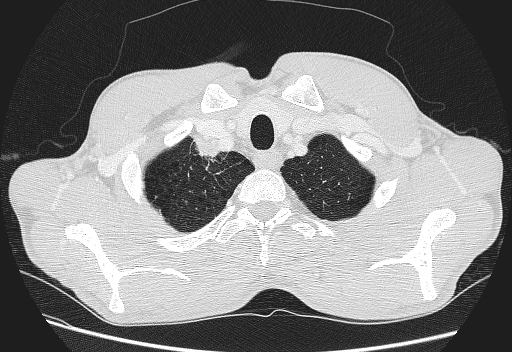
CT of the lungs, contrast-enhanced, three axial slices from top to bottom, lung window settings.
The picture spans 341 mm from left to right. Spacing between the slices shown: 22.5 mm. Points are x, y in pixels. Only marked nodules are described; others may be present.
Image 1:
A solid nodule is seen in the apical zone of the right lung, anteriorly; it measures about 1.9 x 1.0 cm on this slice. This slice passes near its upper edge. It lies at (204, 149).
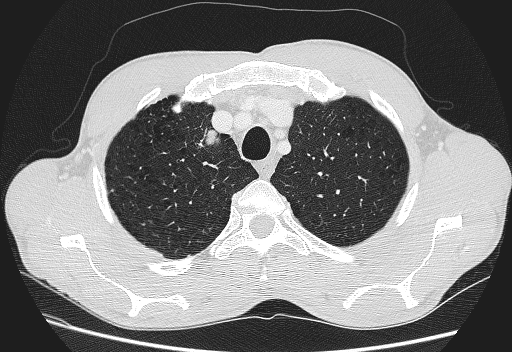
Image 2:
At this level it is about 1.0 x 0.8 cm. It is larger on the slices above. It lies at (211, 138).
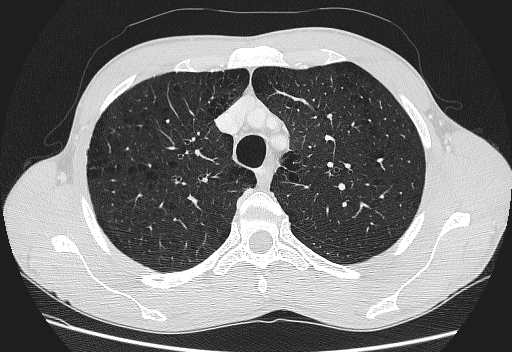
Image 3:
No nodule is marked on this slice.
Summary: Nodule in the right apical lung, up to 1.9 cm on these images.